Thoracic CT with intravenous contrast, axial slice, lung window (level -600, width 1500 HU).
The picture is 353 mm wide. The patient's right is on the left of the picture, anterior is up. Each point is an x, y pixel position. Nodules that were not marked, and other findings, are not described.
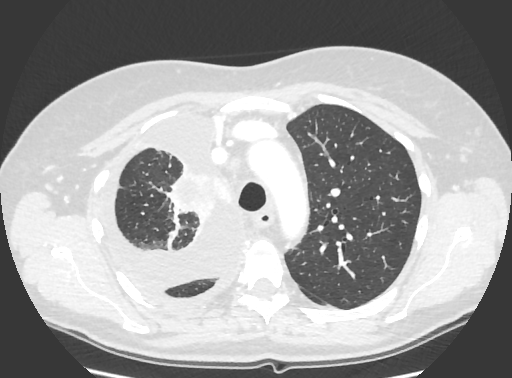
On this image: This slice shows a solid lung mass of about 36 by 31 mm in the right upper lobe. Position: (193, 193).